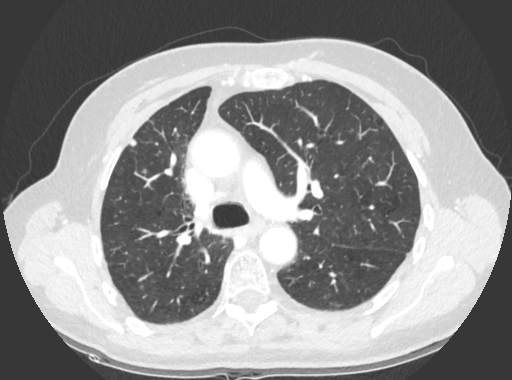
CT of the lungs, axial slice, lung window settings.
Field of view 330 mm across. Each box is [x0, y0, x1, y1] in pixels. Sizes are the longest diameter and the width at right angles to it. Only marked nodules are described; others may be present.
{"findings": "A nodule is seen in the upper zone of the right lung, anterior, against the costal pleura; it measures about 0.6 x 0.5 cm on this slice.", "position": "Its bounding box is [130, 139, 137, 146].", "impression": "Nodule in the right upper lung, 0.6 cm."}